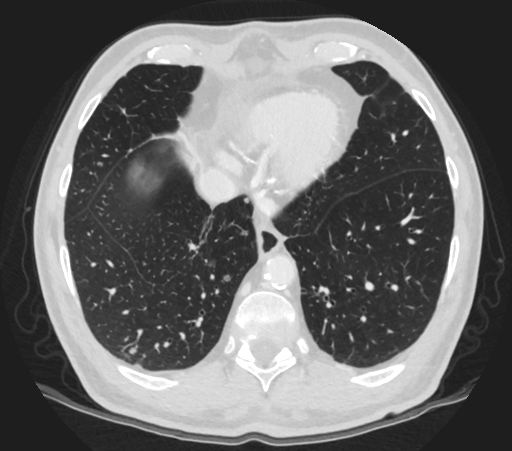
Thoracic CT, contrast-enhanced, axial image, lung window (level -450, width 1500 HU).
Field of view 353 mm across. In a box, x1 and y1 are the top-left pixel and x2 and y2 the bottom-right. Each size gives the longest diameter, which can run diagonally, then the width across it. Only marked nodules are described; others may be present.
There are three pulmonary nodules on this slice. (1) 5 mm lung nodule in the right basal zone, posteriorly, peripheral, within x1=130 y1=349 x2=136 y2=353. (2) Lung nodule, 6 mm, in the basal zone of the right lung, within x1=224 y1=274 x2=230 y2=281. (3) Lung nodule, 5 mm, within x1=244 y1=197 x2=250 y2=202.